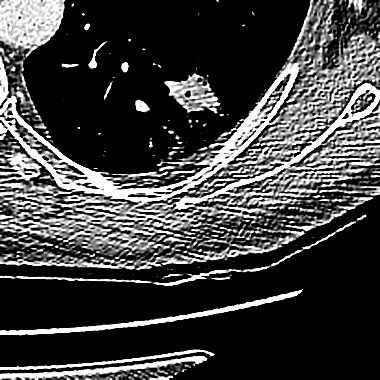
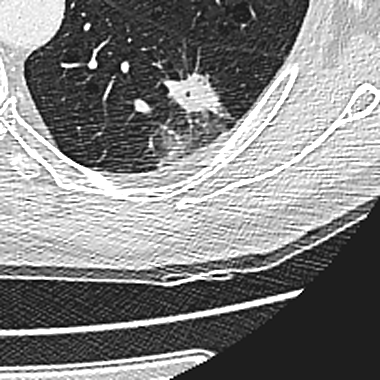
CT of the chest, enlarged axial slice, mediastinal window, then lung window.
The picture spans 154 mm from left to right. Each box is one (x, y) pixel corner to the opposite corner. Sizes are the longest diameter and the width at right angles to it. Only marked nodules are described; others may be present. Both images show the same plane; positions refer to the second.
A mass is seen in the lung; it measures about 39 by 32 mm on this slice. Its bounding box is (160, 75) to (232, 160).